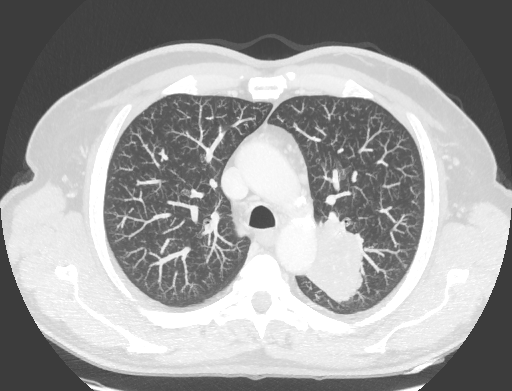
CT of the chest, contrast-enhanced, 9 mm axial MIP, lung window.
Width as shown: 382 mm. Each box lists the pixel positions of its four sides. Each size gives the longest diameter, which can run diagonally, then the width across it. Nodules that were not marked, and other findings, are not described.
Description: This projection shows a solid mass of about 6.4 x 4.4 cm in the upper zone of the left lung, posterior. Position: left=306, top=218, right=363, bottom=302.
Conclusion: Upper zone of the left lung: solid mass, 6.4 cm.